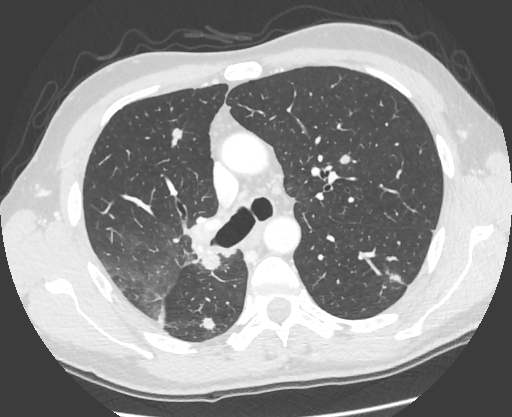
Chest CT, contrast-enhanced, seven axial slices from top to bottom, lung window settings.
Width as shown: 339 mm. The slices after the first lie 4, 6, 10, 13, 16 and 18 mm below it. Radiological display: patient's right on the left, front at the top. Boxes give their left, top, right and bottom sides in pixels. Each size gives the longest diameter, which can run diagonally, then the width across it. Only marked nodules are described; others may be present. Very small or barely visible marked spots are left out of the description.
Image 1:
At least four nodules are seen on this slice. (1) 9 mm nodule in the right lung, anteriorly, away from the chest wall, within left=173, top=128, right=183, bottom=140. (2) 7 mm nodule in the right lung, posterior, within left=204, top=319, right=212, bottom=328. (3) 7 mm nodule in the left lung, surrounded by aerated lung, within left=340, top=156, right=349, bottom=164. (4) Solid nodule, 6 mm, in the left lung, posterior, within left=392, top=275, right=401, bottom=282.
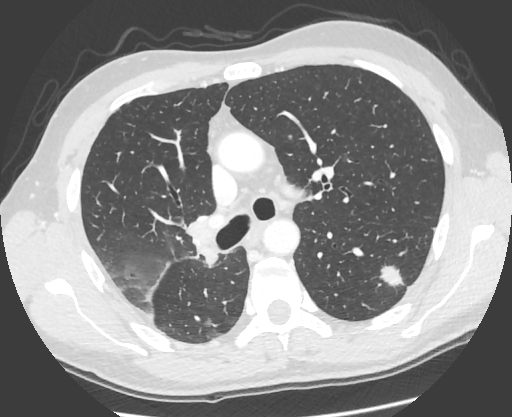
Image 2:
A solid nodule is seen in the left lung, posterior, close to the pleura; it measures about 18 x 12 mm on this slice. It lies about 3 mm from the chest wall pleura. Position: left=380, top=267, right=404, bottom=285.
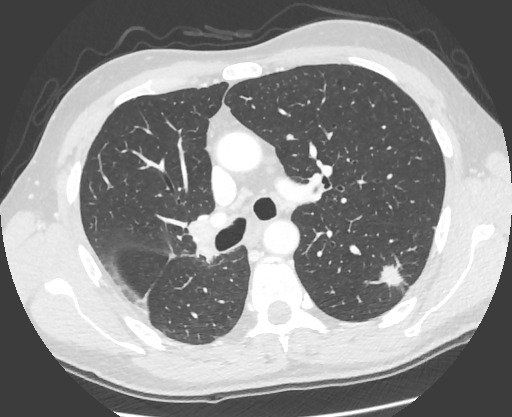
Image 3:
This slice shows a solid nodule of about 14 x 13 mm in the left lung, posteriorly, subpleural. It lies within left=383, top=266, right=401, bottom=284.
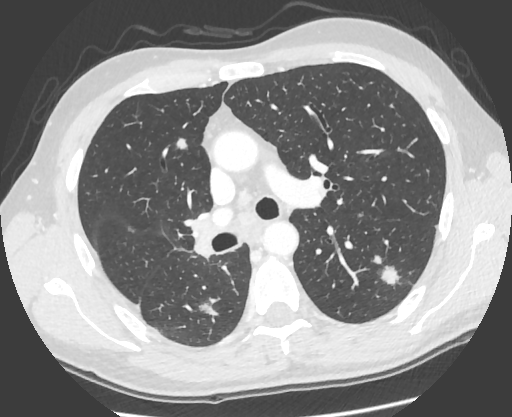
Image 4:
This slice shows four pulmonary nodules. (1) 9 mm nodule in the mid zone of the right lung, anteriorly, surrounded by aerated lung, within left=177, top=139, right=187, bottom=151. (2) Nodule, 7 mm, in the right mid zone, posterior, within left=201, top=304, right=210, bottom=312. (3) Nodule, 6 mm, in the mid zone of the left lung, posteriorly, away from the chest wall, within left=375, top=254, right=381, bottom=263. (4) Solid nodule, 14 x 9 mm, in the left lung, posteriorly, within left=383, top=264, right=397, bottom=283.
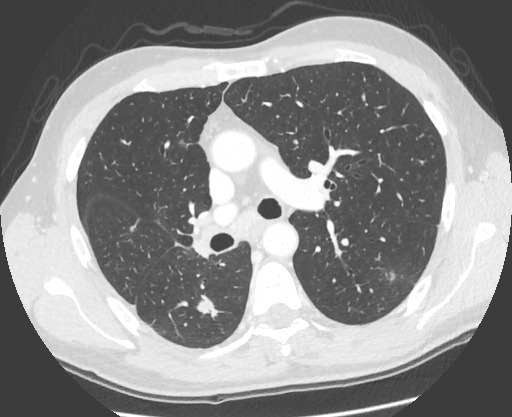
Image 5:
There is a round nodule in the right mid lung, posterior, away from the chest wall, measuring about 11 x 10 mm. Location on the image: left=198, top=298, right=213, bottom=312.
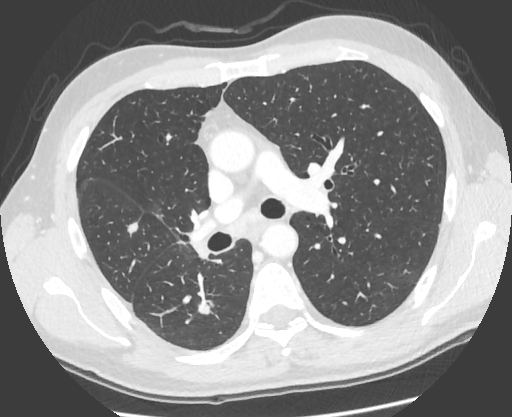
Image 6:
There are two pulmonary nodules on this slice. (1) Nodule, 8 x 6 mm, in the right mid zone, away from the chest wall, within left=128, top=223, right=137, bottom=233. (2) 7 mm nodule in the right mid zone, posterior, within left=200, top=303, right=209, bottom=312.
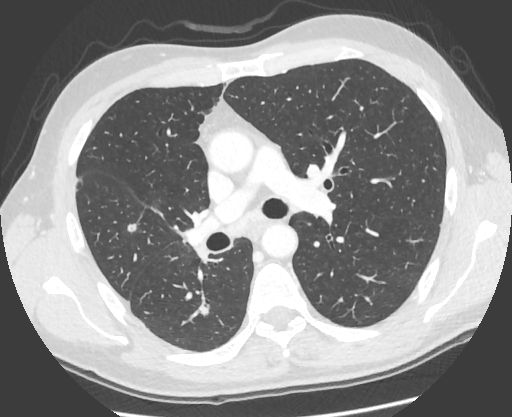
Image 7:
There are two pulmonary nodules on this slice. (1) Nodule, 7 x 5 mm, in the mid zone of the right lung, surrounded by aerated lung, within left=129, top=224, right=137, bottom=232. (2) Nodule, 5 mm, in the mid zone of the right lung, posterior, within left=201, top=308, right=208, bottom=315.
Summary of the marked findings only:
These slices show multiple nodules in both lungs.